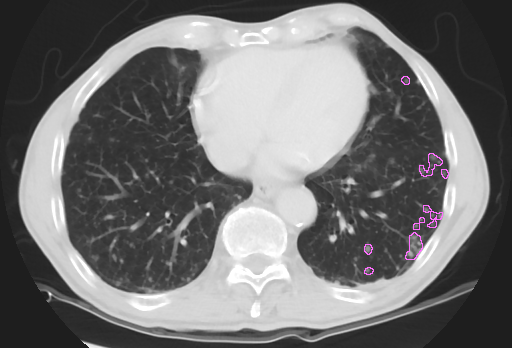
CT of the lungs, transverse slice, lung window.
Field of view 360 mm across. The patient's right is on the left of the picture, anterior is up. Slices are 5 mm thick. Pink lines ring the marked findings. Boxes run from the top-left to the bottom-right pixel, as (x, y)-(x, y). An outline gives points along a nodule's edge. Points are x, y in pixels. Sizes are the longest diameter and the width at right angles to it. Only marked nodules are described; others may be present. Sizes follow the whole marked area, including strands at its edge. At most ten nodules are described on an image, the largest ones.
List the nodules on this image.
At least 11 nodules are seen on this slice. (1) Nodule, 6 mm, in the left lower zone, posteriorly, surrounded by aerated lung, within (365, 245)-(371, 253). (2) Nodule, 5 mm, in the left lower lung, posteriorly, peripheral, within (365, 268)-(372, 273). (3) 5 mm nodule in the lower zone of the left lung, anterior, peripheral, within (402, 77)-(408, 83). (4) 19 by 10 mm lesion in the left basal zone, posteriorly, outline (414, 233) (410, 236) (410, 251) (407, 253) (406, 256) (407, 258) (413, 258) (421, 247) (419, 237). (5) 4 mm nodule in the left lower lung, posterior, subpleural, at (416, 226). (6) Nodule, 5 mm, in the left lower zone, posterior, in contact with the chest wall pleura, within (424, 206)-(430, 211). (7) 16 by 12 mm irregular nodule or cluster of touching nodules in the left lower lung, outline (432, 154) (429, 155) (430, 167) (428, 172) (426, 173) (422, 166) (420, 166) (420, 170) (424, 175) (431, 173) (430, 169) (434, 163) (439, 164) (441, 162). (8) Nodule, 6 by 3 mm, in the lower zone of the left lung, posterior, in contact with the chest wall pleura, within (428, 220)-(435, 226). (9) 7 mm irregular nodule or cluster of touching nodules in the left lower lung, posteriorly, against the costal pleura, within (431, 212)-(441, 218). (10) Nodule, 6 by 4 mm, in the lower zone of the left lung, at (444, 172).